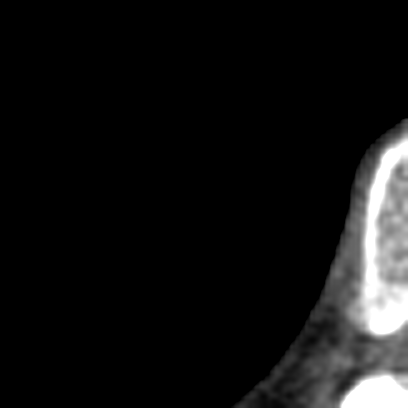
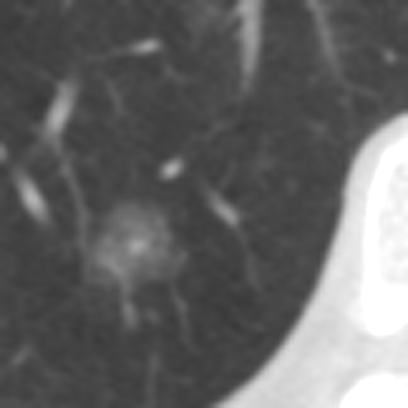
Thoracic CT, magnified transverse slice, mediastinal window, then lung window.
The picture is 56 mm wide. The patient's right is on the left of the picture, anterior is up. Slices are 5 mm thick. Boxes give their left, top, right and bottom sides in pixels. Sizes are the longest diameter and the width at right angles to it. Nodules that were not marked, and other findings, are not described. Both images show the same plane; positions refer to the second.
Description: A round nodule is seen in the lung, away from the chest wall; it measures about 13 x 12 mm on this slice. Its bounding box is left=86, top=201, right=170, bottom=291.
Impression: Nodule in the lung, 13 mm.